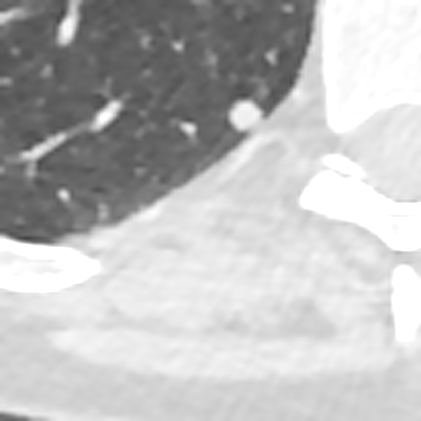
Chest CT, axial image, magnified, lung window (level -600, width 1500 HU).
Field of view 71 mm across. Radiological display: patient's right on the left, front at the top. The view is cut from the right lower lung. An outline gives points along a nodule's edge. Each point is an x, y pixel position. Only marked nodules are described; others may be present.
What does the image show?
There is a pulmonary nodule in the right lower zone, measuring about 6 mm.
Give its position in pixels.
Outline: (242, 103) (233, 113) (234, 121) (249, 132) (260, 129) (264, 111).